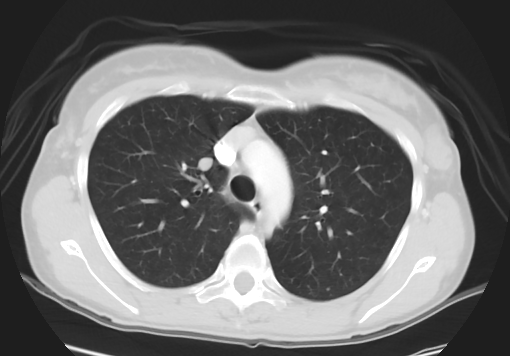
CT of the lungs, whole-chest slice followed by magnified views.
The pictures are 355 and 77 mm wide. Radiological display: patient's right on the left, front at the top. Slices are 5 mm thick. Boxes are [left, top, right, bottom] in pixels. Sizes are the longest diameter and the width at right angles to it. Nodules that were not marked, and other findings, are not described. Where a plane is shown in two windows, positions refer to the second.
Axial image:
This slice shows an ovoid nodule of about 1.2 x 0.9 cm in the right upper lobe. Location on the image: [198, 158, 212, 170].
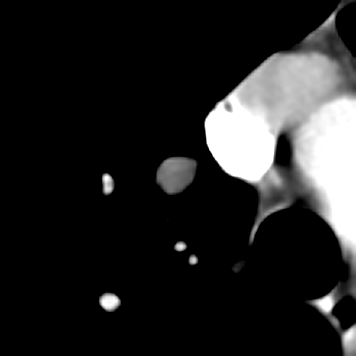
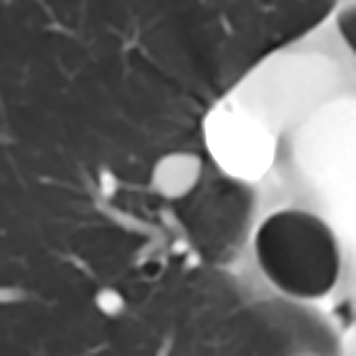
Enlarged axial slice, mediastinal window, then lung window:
A nodule is seen in the right upper lobe; it measures about 1.2 x 0.9 cm on this slice. It lies within [152, 155, 200, 196].
Conclusion: Nodule in the right upper lobe, up to 1.2 cm on these images.